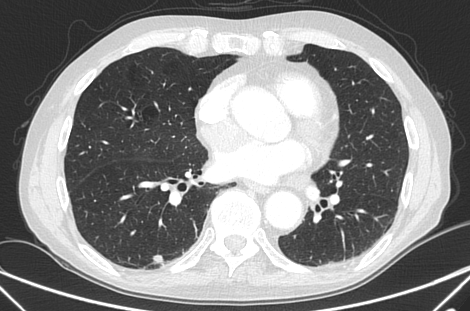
Chest CT, contrast-enhanced, six axial slices from top to bottom, lung window settings.
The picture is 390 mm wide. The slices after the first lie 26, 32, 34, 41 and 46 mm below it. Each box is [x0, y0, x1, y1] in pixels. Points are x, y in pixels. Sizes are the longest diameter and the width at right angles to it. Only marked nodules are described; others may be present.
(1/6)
Solid nodule in the right lung, posteriorly, about 0.9 x 0.8 cm. It lies within [154, 255, 163, 264].
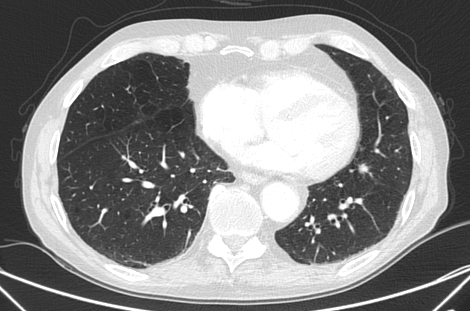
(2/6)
Two nodules are seen on this slice. (1) Nodule, 0.4 x 0.3 cm, in the right lower zone, at (123, 157). (2) 1.0 x 0.8 cm solid nodule in the left lower lobe, away from the chest wall, within [358, 164, 368, 173].
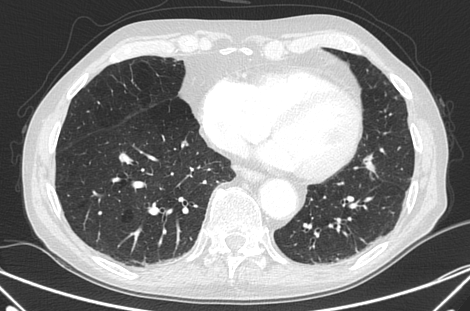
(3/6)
Three nodules are seen on this slice. (1) Nodule, 0.9 x 0.7 cm, in the right lower lung, away from the chest wall, within [119, 153, 129, 161]. (2) Nodule, 0.4 x 0.2 cm, in the right lower lung, at (185, 141). (3) Solid nodule, 0.9 x 0.5 cm, in the left lower lobe, within [367, 164, 375, 173].
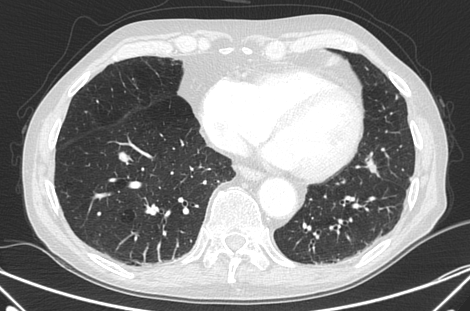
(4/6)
This slice shows two pulmonary nodules. (1) Nodule, 0.9 x 0.6 cm, in the right lower zone, away from the chest wall, within [119, 153, 127, 162]. (2) 0.8 x 0.7 cm solid nodule in the left lower lobe, within [370, 165, 377, 173].
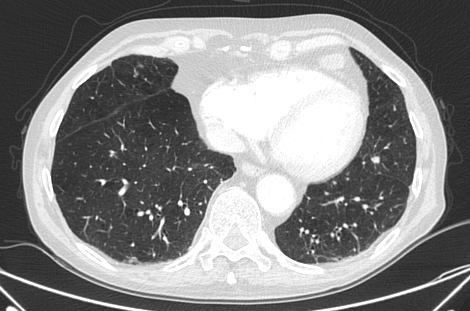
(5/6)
There are two pulmonary nodules on this slice. (1) 0.7 x 0.4 cm solid nodule in the right lower lobe, posterior, within [129, 257, 137, 262]. (2) Solid nodule, 0.4 x 0.4 cm, in the left lower lobe, at (377, 159).
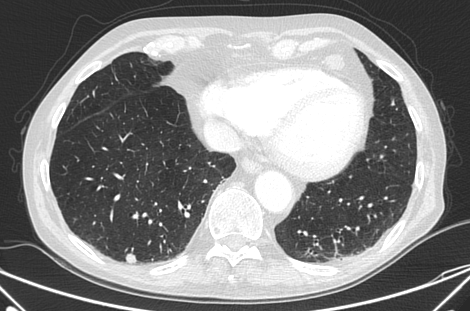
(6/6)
A rounded solid nodule is seen in the right lower lobe, posterior, in contact with the chest wall pleura; it measures about 1.1 x 0.9 cm on this slice. It is dense throughout, with no ground-glass part. Position: [126, 253, 137, 264].
Impression: These slices show multiple nodules in both lungs.